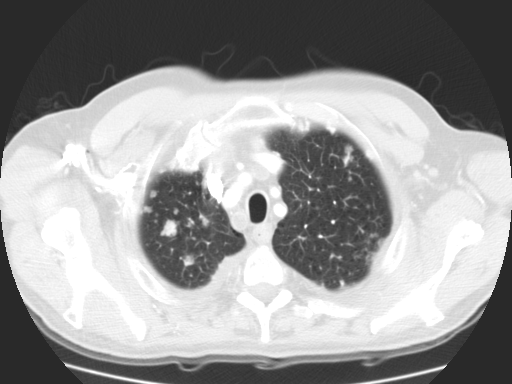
Thoracic CT, transverse slice, lung window settings.
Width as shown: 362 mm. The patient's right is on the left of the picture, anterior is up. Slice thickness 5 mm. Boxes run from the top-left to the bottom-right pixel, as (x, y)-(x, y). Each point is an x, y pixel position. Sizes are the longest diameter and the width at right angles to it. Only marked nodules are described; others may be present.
Description: Seven nodules are seen on this slice. (1) 0.6 x 0.4 cm lung nodule in the right upper lung, in contact with the chest wall pleura, within (144, 206)-(152, 212). (2) 0.6 x 0.5 cm lung nodule in the upper zone of the right lung, anterior, close to the pleura, within (150, 191)-(156, 198). (3) Lung nodule, 1.4 x 1.2 cm, in the right upper zone, away from the chest wall, within (161, 220)-(176, 236). (4) 0.4 x 0.3 cm lung nodule in the upper zone of the right lung, away from the chest wall, at (176, 210). (5) Lung nodule, 0.8 x 0.8 cm, in the right upper zone, posteriorly, within (184, 256)-(194, 266). (6) Lung nodule, 0.6 x 0.5 cm, in the right upper zone, surrounded by aerated lung, within (202, 219)-(209, 227). (7) Lung nodule, 0.6 x 0.6 cm, in the left upper lung, anterior, within (345, 146)-(353, 153).
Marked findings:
Multiple pulmonary nodules in both lungs, up to 1.4 cm here.